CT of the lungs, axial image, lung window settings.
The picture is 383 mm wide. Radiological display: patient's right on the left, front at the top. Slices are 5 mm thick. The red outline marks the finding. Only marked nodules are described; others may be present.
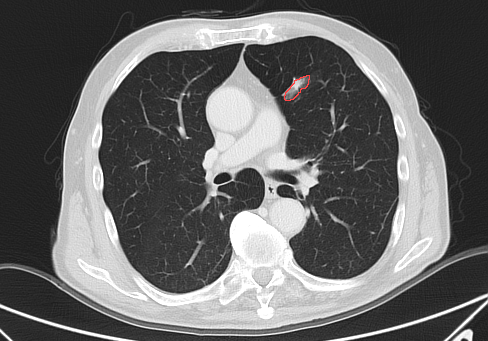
- Findings: There is a nodule in the left mid zone, anteriorly, surrounded by aerated lung, measuring about 25 x 9 mm.
- Impression: Mid zone of the left lung: nodule, 25 mm.